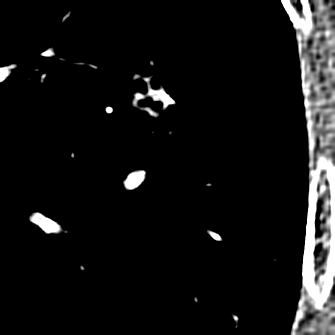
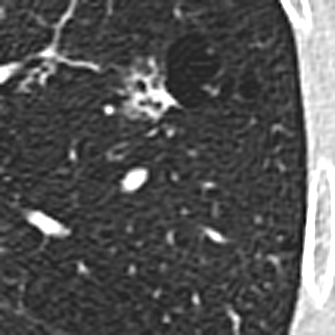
CT of the lungs, targeted axial image, mediastinal window, then lung window.
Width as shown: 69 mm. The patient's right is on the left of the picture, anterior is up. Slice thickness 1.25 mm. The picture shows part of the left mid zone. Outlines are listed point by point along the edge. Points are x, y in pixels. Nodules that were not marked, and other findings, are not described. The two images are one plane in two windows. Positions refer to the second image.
Findings: A part-solid nodule is seen in the mid zone of the left lung, surrounded by aerated lung; it measures about 1.3 x 1.1 cm on this slice. A solid component lies within ground-glass opacity. The solid part measures about 9 mm. It looks smaller on the mediastinal window, where the ground-glass part disappears. Its outline runs through 144,62 134,69 127,86 127,118 156,123 176,101 160,69 153,62.
IMPRESSION: 1.3 cm part-solid nodule in the left mid zone.